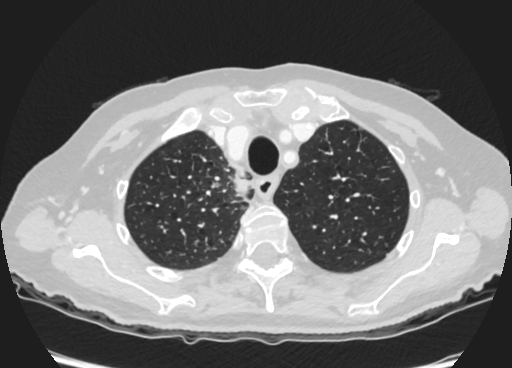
Chest CT, six axial slices from top to bottom, lung window settings.
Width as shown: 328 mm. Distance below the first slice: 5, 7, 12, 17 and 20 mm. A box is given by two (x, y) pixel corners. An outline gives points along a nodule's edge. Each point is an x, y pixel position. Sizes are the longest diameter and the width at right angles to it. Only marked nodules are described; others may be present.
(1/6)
A solid nodule is seen in the right upper lobe; it measures about 1.2 x 1.0 cm on this slice. It is larger on the slices below. Its outline runs through (237, 180) (235, 182) (236, 189) (240, 195) (246, 196) (250, 183) (245, 180).
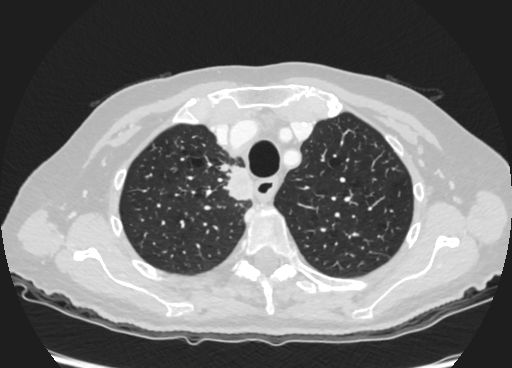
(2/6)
There are two pulmonary nodules on this slice. (1) 0.5 x 0.4 cm nodule in the right upper lobe, within (222, 166)-(229, 170). (2) Solid nodule, 2.4 x 1.8 cm, in the right upper lobe, against the mediastinum or hilum, outline (231, 167) (232, 179) (228, 185) (230, 188) (231, 196) (240, 200) (252, 198) (253, 186) (249, 174) (238, 167).
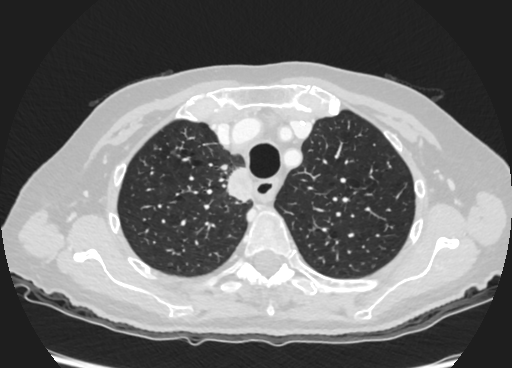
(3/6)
This slice shows two pulmonary nodules. (1) Nodule, 0.3 x 0.2 cm, in the right upper lobe, at (224, 168). (2) 2.2 x 1.6 cm solid nodule in the right upper lobe, abutting the mediastinal or hilar structures, outline (239, 168) (231, 178) (229, 192) (230, 194) (244, 202) (251, 197) (252, 180) (248, 177) (246, 168).
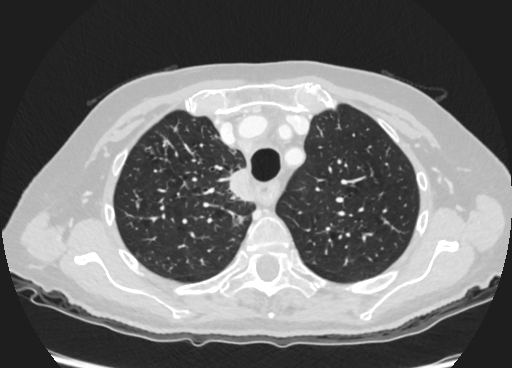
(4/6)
This slice shows a solid nodule of about 2.1 x 1.5 cm in the right upper lobe, abutting the mediastinal or hilar structures. It is of uniform soft-tissue density and hides the vessels within it. Outline: (230, 177) (230, 187) (235, 194) (243, 200) (253, 200) (254, 194) (245, 170) (243, 169).
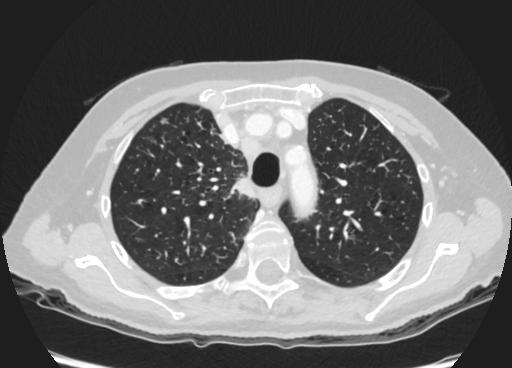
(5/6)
This slice shows two pulmonary nodules. (1) Nodule, 0.4 x 0.3 cm, in the right upper lobe, anterior, peripheral, at (164, 121). (2) Solid nodule, 1.5 x 1.0 cm, in the right upper lobe, outline (237, 183) (238, 192) (245, 193) (251, 197) (255, 197) (255, 194) (250, 188) (246, 179) (242, 179).
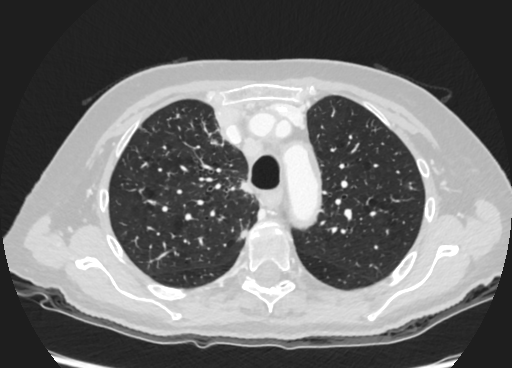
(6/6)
Two nodules are seen on this slice. (1) Nodule, 0.5 x 0.3 cm, in the right upper zone, within (241, 231)-(247, 237). (2) 0.8 x 0.4 cm solid nodule in the right upper lobe, within (242, 184)-(252, 192).
IMPRESSION: These slices show multiple nodules in the right lung.